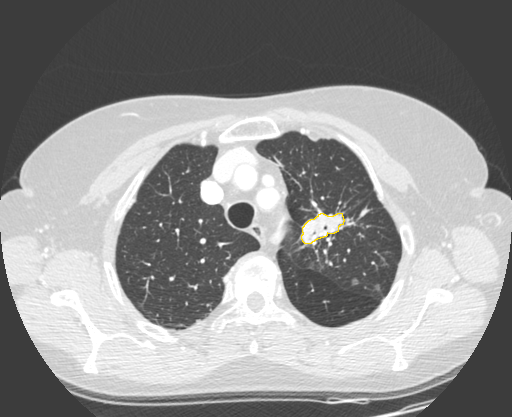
Chest CT with intravenous contrast, transverse slice, lung window (level -600, width 1600 HU).
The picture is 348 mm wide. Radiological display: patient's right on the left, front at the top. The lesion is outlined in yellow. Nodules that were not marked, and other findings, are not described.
Findings: A solid mass is seen in the left upper lung, surrounded by aerated lung; it measures about 32 x 16 mm on this slice. It is of uniform soft-tissue density and hides the vessels within it.